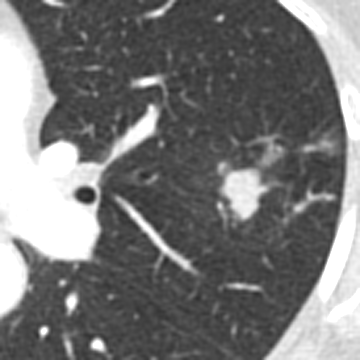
Chest CT, targeted axial image, lung window (level -550, width 1400 HU).
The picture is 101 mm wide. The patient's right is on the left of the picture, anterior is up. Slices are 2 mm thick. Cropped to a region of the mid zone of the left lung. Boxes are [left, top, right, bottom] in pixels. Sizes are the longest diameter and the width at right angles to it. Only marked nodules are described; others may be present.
- Findings: This slice shows a solid pulmonary nodule of about 16 by 14 mm in the left mid lung, surrounded by aerated lung.
- Appearance: It is of uniform soft-tissue density and hides the vessels within it.
- Position: It lies within [218, 168, 264, 222].